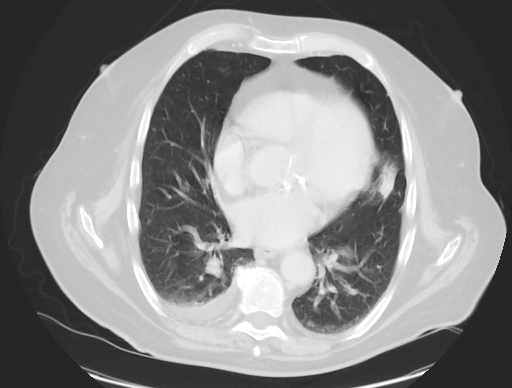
CT of the chest, contrast-enhanced, axial slice, lung window settings.
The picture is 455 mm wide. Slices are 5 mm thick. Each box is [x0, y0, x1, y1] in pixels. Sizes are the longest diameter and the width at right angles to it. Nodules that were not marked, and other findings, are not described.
Description: This slice shows a solid mass of about 3.5 x 1.7 cm in the left basal zone. Its bounding box is [377, 161, 399, 199].